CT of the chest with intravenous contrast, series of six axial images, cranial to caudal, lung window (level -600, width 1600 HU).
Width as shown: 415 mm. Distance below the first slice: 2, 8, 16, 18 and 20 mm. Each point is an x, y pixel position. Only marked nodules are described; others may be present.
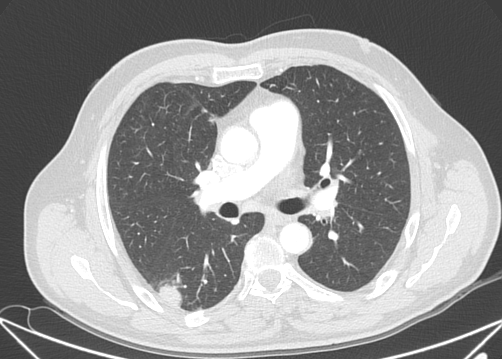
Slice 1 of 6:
There are three pulmonary nodules on this slice. (1) Solid nodule, 2.4 x 1.5 cm, in the mid zone of the right lung, posteriorly, at (170, 293). (2) Nodule, 0.5 x 0.4 cm, in the right mid zone, anteriorly, at (203, 110). (3) 0.8 x 0.7 cm nodule in the right mid zone, anterior, at (213, 117).
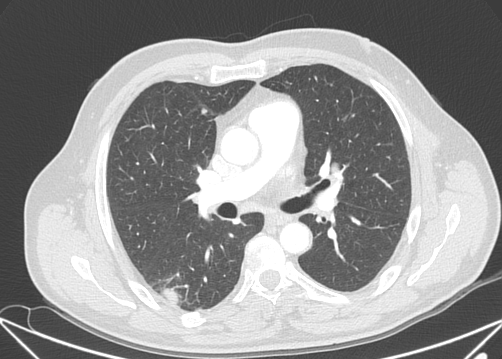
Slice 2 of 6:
This slice shows two pulmonary nodules. (1) Solid nodule, 1.9 x 1.0 cm, in the right mid lung, posterior, at (170, 294). (2) Nodule, 0.6 x 0.6 cm, in the right mid zone, anterior, at (204, 112).
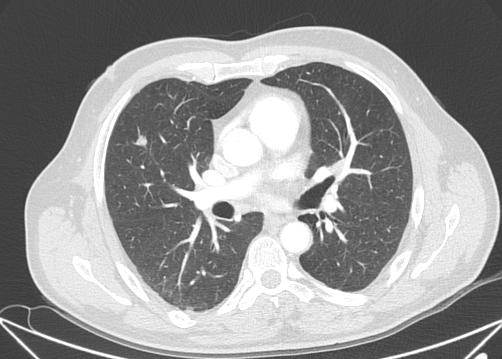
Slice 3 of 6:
This slice shows a rounded nodule of about 1.0 x 1.0 cm in the right mid lung, anterior, away from the chest wall. Position: (143, 141).
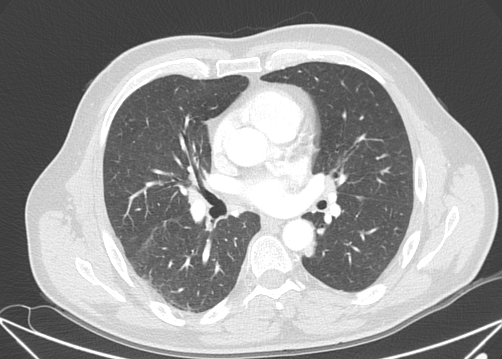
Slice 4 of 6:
This slice shows a solid lesion of about 1.4 x 1.0 cm in the left mid zone, posteriorly, against the mediastinum or hilum. It is of uniform soft-tissue density and hides the vessels within it. It lies at (309, 251).
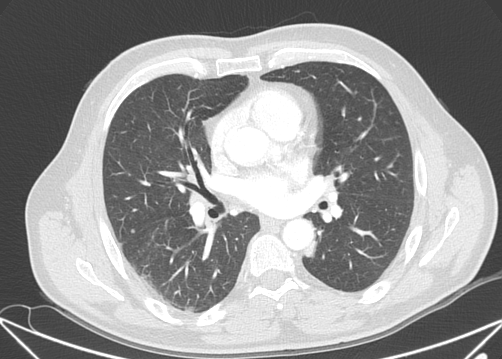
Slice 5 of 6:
Two nodules are seen on this slice. (1) 0.4 x 0.2 cm nodule in the right mid zone, at (133, 230). (2) Solid lesion, 1.5 x 0.8 cm, in the left mid lung, posterior, abutting the mediastinal or hilar structures, at (309, 253).
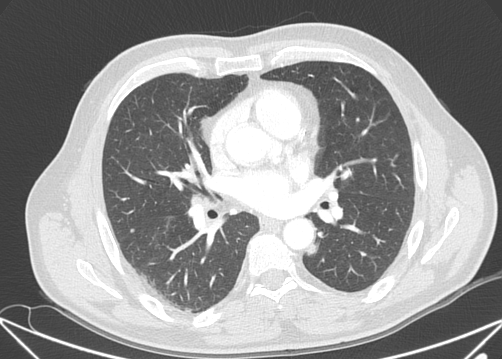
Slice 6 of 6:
There are two pulmonary nodules on this slice. (1) 0.5 x 0.3 cm nodule in the mid zone of the right lung, at (132, 230). (2) 1.0 x 0.6 cm solid lesion in the left mid zone, posterior, at (313, 248).
IMPRESSION: Multiple pulmonary nodules in both lungs.